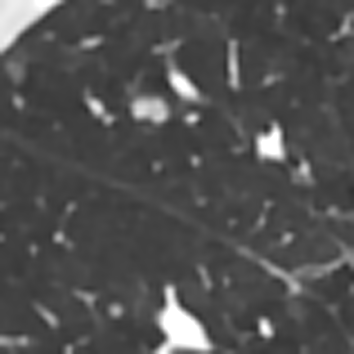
CT of the lungs, magnified axial slice, lung window settings.
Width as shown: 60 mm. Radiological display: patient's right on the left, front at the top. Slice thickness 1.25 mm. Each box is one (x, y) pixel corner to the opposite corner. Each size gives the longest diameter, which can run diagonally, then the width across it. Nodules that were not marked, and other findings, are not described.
This slice shows a lesion of about 7 by 4 mm in the lung. Location on the image: (132, 99) to (169, 124).